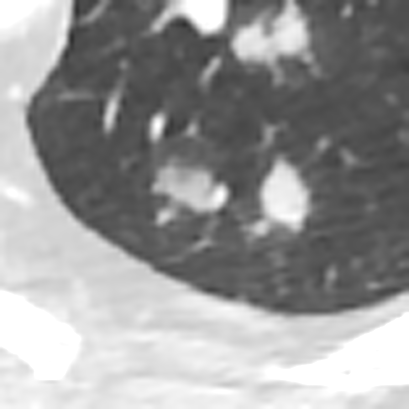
Thoracic CT, enlarged axial slice, lung window (level -600, width 1500 HU).
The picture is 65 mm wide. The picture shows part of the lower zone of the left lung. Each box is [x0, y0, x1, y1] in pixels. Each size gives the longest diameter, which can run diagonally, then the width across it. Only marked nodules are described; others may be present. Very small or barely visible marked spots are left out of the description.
Findings: This slice shows at least two nodules. (1) 1.1 x 1.0 cm solid nodule in the left lung, within [157, 152, 214, 214]. (2) Solid nodule, 1.2 x 0.7 cm, in the left lower lung, subpleural, within [267, 157, 303, 230].
Conclusion: Multiple pulmonary nodules, up to 1.2 cm here.